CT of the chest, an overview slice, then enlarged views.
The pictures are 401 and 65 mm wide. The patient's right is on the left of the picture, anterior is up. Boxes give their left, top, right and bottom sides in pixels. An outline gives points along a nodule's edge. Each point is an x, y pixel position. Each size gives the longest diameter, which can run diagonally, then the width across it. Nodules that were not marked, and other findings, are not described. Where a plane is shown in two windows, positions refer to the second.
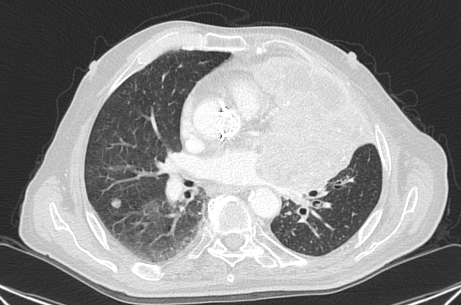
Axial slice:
There is a round solid lung nodule in the right lung, posteriorly, measuring about 9 mm. Location on the image: left=112, top=198, right=121, bottom=208.
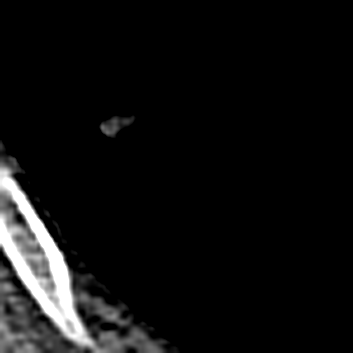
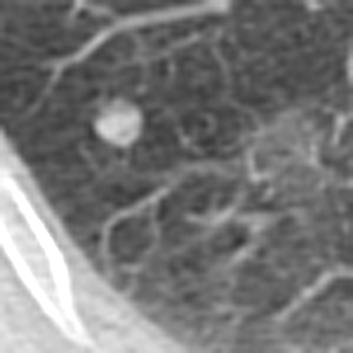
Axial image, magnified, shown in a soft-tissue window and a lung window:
It measures about 9 mm on this slice. Its outline runs through (122, 101) (99, 120) (99, 133) (130, 148) (145, 132) (145, 116) (134, 104).
Conclusion: Solid lung nodule in the right lung, up to 9 mm on these images.